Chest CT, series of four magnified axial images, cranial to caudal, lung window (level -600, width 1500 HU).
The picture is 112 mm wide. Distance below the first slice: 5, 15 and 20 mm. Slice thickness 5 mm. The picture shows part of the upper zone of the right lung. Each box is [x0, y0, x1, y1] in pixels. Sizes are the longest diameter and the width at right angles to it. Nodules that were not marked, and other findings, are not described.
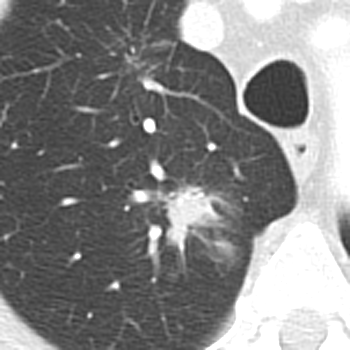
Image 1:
A solid lung nodule is seen in the right upper zone, surrounded by aerated lung; it measures about 21 x 19 mm on this slice. Its bounding box is [167, 190, 224, 253].
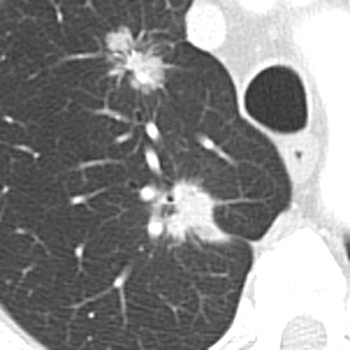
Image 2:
This slice shows three pulmonary nodules. (1) 9 mm solid lung nodule in the right lung, within [107, 28, 135, 55]. (2) 15 x 14 mm solid lung nodule in the right lung, within [127, 51, 166, 94]. (3) 20 x 16 mm solid lung nodule in the right upper zone, within [169, 188, 224, 242].
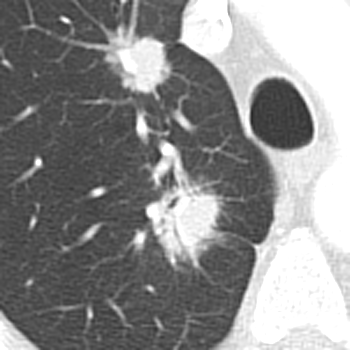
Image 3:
This slice shows two pulmonary nodules. (1) Solid lung nodule, 16 x 11 mm, in the right lung, within [132, 42, 171, 89]. (2) 17 x 12 mm solid lung nodule in the right upper zone, within [181, 195, 219, 245].
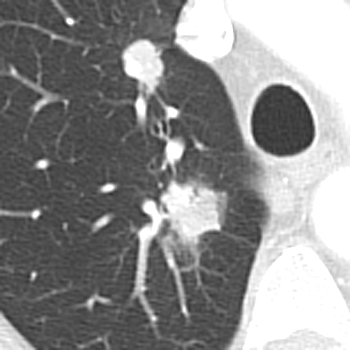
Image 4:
This slice shows two pulmonary nodules. (1) 17 x 10 mm solid lung nodule in the right lung, within [129, 42, 164, 93]. (2) Solid lung nodule, 20 x 19 mm, in the upper zone of the right lung, surrounded by aerated lung, within [165, 188, 219, 242].
Summary: Two nodules are seen on these slices in the right lung.